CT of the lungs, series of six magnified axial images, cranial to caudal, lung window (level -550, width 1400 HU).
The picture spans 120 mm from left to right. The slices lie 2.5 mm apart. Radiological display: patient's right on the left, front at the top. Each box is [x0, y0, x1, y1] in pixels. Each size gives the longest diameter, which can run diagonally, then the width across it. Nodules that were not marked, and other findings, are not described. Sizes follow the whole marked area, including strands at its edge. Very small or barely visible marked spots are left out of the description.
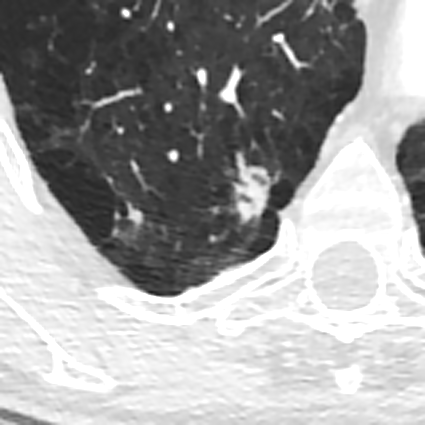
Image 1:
This slice shows two pulmonary nodules. (1) 4 mm nodule, within [131, 209, 143, 223]. (2) 14 by 8 mm solid nodule, within [238, 179, 266, 225].
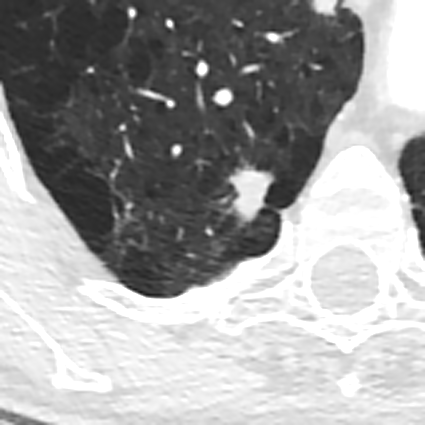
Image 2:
A solid nodule is seen in the lung; it measures about 14 by 10 mm on this slice. Location on the image: [234, 171, 269, 217].
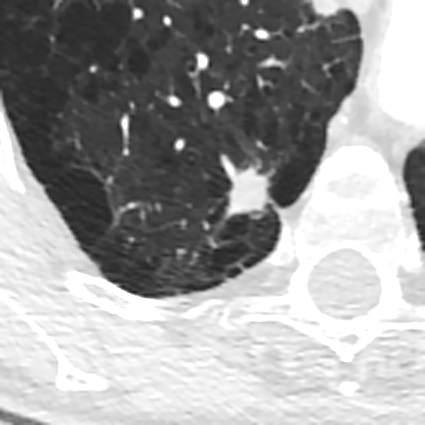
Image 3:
A solid nodule is seen in the lung; it measures about 15 by 11 mm on this slice. Its bounding box is [230, 169, 266, 216].
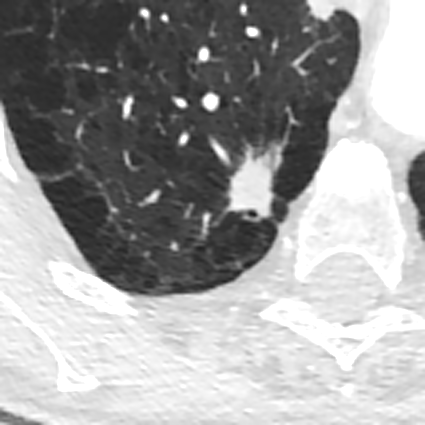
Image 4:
A solid nodule is seen in the lung; it measures about 18 by 14 mm on this slice. It is of uniform soft-tissue density and hides the vessels within it. It lies within [230, 158, 272, 218].
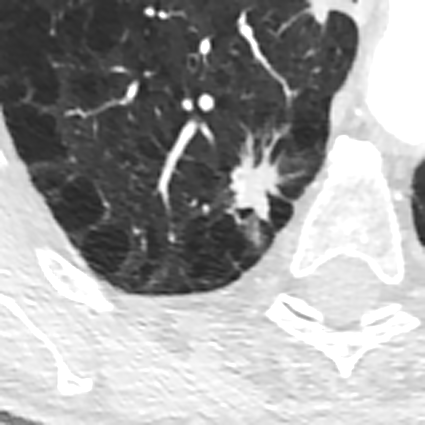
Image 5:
A cluster of touching nodules or irregular nodule is seen in the lung; it measures about 22 by 14 mm on this slice. Position: [230, 146, 280, 222].
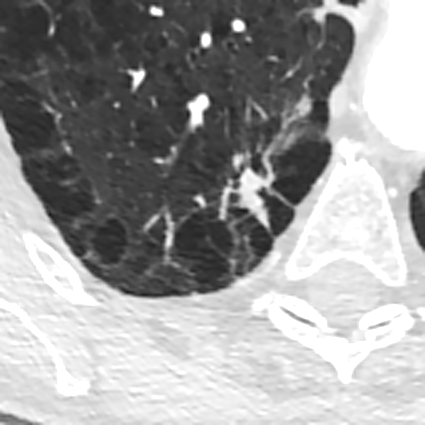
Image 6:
This slice shows three pulmonary nodules. (1) 18 by 9 mm solid nodule, within [241, 168, 269, 229]. (2) Nodule, 6 by 4 mm, within [299, 95, 312, 117]. (3) Solid nodule, 4 mm, within [315, 8, 327, 20].
Summary: Multiple pulmonary nodules.